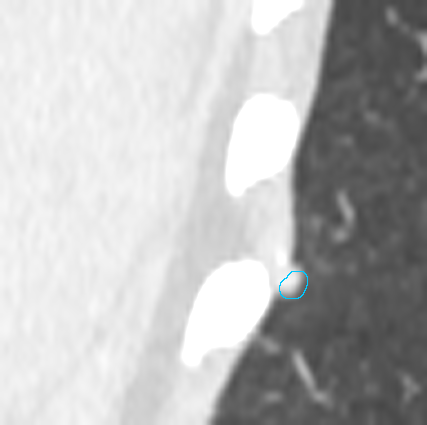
Chest CT, magnified coronal reconstruction, lung window settings.
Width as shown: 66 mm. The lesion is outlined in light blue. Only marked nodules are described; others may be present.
{"findings": "A nodule is seen in the lung; it measures about 4 mm on this plane."}